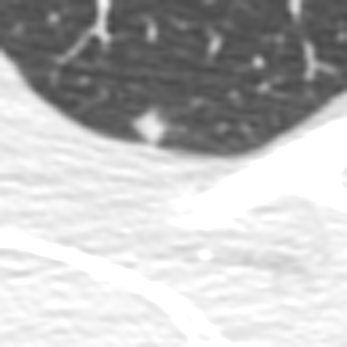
CT of the lungs, enlarged transverse slice, lung window.
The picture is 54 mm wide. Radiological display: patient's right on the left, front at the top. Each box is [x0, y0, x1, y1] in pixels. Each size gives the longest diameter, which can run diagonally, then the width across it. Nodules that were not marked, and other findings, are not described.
Nodule in the lung, against the costal pleura, about 6 by 4 mm. Its bounding box is [135, 108, 164, 139].